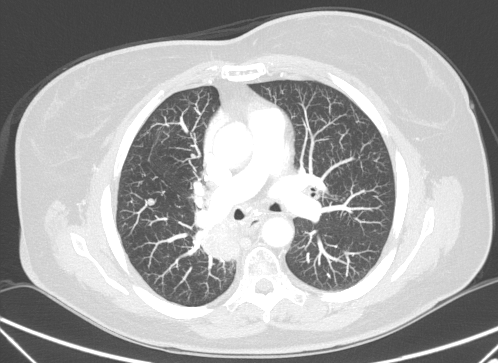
CT of the lungs, axial maximum intensity projection, 10 mm slab, lung window settings.
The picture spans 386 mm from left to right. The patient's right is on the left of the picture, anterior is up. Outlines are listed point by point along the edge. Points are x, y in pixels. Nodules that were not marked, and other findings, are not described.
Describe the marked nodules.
There are two pulmonary lesions on this projection. (1) 5 mm nodule in the right mid lung, at (150, 202). (2) 33 x 33 mm solid mass in the mid zone of the right lung, posteriorly, outline (205, 234) (202, 245) (207, 254) (224, 261) (239, 259) (242, 253) (237, 241) (240, 234) (239, 227) (230, 222) (221, 221).